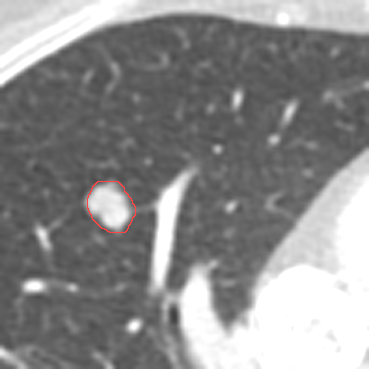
CT of the lungs, axial slice, magnified, lung window settings.
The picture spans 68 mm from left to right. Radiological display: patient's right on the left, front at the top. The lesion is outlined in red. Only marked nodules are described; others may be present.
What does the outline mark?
This slice shows a solid nodule of about 1.0 x 0.7 cm in the lung, away from the chest wall.